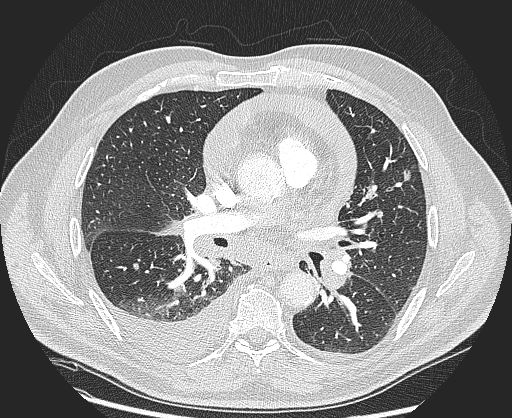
CT of the chest, series of four axial images, cranial to caudal, lung window settings.
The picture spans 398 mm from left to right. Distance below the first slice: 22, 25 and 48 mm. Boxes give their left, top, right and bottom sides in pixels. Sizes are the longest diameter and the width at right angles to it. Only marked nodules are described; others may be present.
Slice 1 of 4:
No marked nodule on this slice.
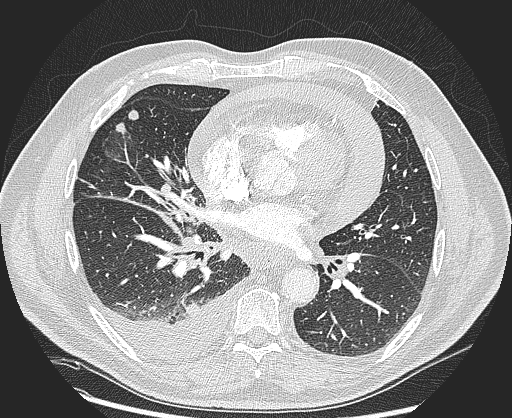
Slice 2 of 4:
There is a solid lung nodule in the right lung, anteriorly, close to the pleura, measuring about 0.7 x 0.7 cm. It is of uniform soft-tissue density and hides the vessels within it. Distance to the pleura is about 8 mm. Position: left=129, top=111, right=137, bottom=119.
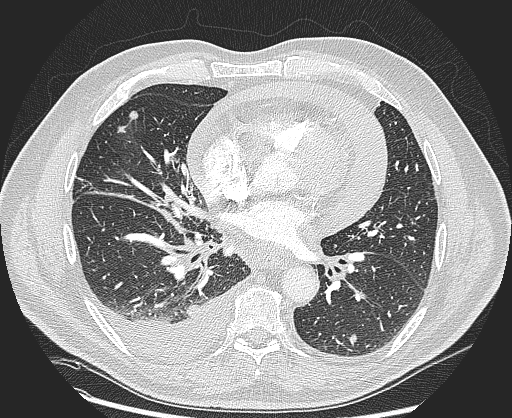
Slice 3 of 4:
The lung nodule measures about 0.6 x 0.6 cm here. Location on the image: left=131, top=112, right=137, bottom=118.
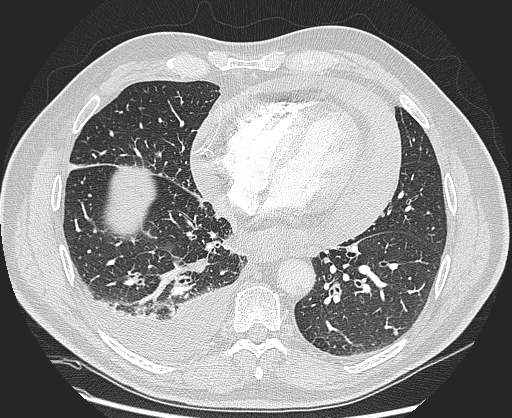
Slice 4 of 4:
No nodule is marked on this slice.
IMPRESSION: Solid lung nodule in the right lung. It has a volume of about 190 mm³ and a craniocaudal extent of 8 mm.